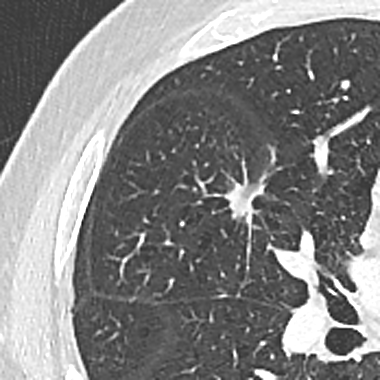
Chest CT, eight enlarged axial slices from top to bottom, lung window (level -600, width 1600 HU).
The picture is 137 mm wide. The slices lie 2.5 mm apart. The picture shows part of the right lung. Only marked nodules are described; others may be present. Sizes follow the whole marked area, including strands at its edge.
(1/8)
There is a solid lung mass in the right lung, measuring about 17 x 12 mm. This slice passes near its upper edge.
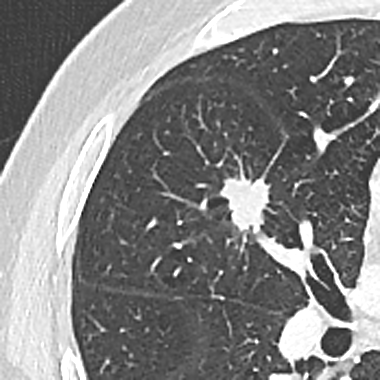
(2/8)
It measures about 23 x 18 mm on this slice. It is larger on the slices below.
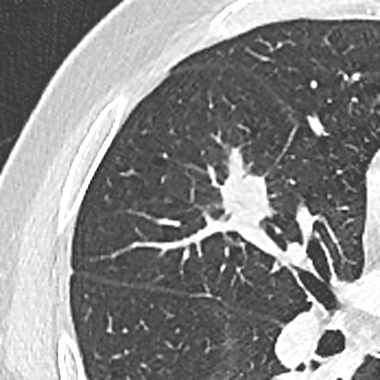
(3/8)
The lung mass measures about 31 x 18 mm here.
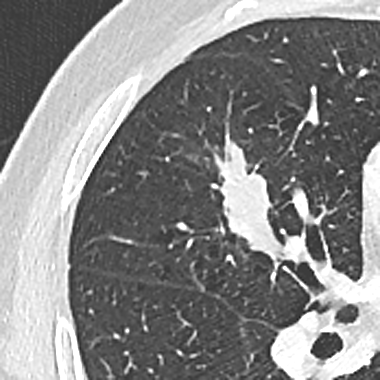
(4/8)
About 47 x 20 mm here. It is of uniform soft-tissue density and hides the vessels within it.
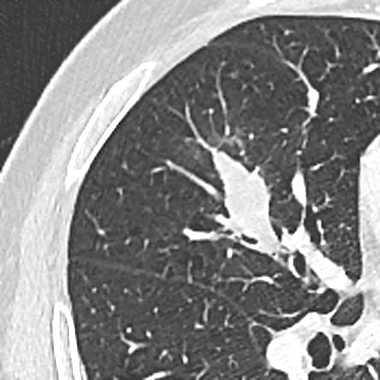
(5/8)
It measures about 46 x 19 mm on this slice.
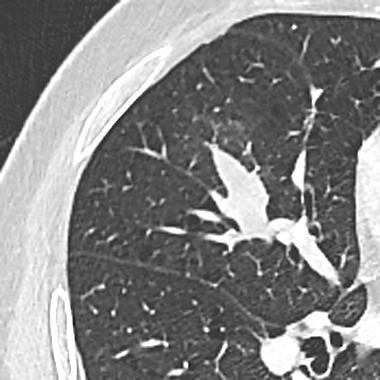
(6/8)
About 37 x 19 mm here.
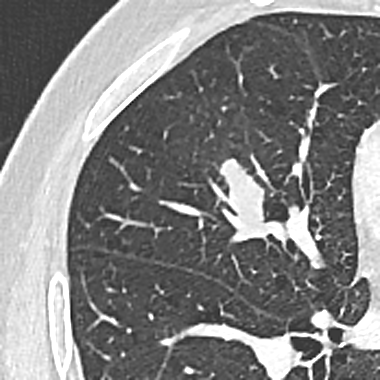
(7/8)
About 29 x 14 mm here.
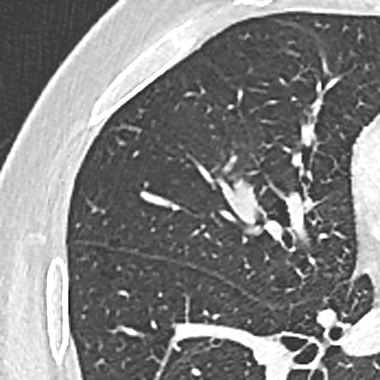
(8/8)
It measures about 16 x 9 mm on this slice. This slice passes near its lower edge.
Impression: Solid lung mass in the right lung. It has a volume of about 6.5 mL and a craniocaudal extent of 21 mm. A lung mass over 3 cm is treated as cancer until proven otherwise and usually needs PET/CT and tissue sampling.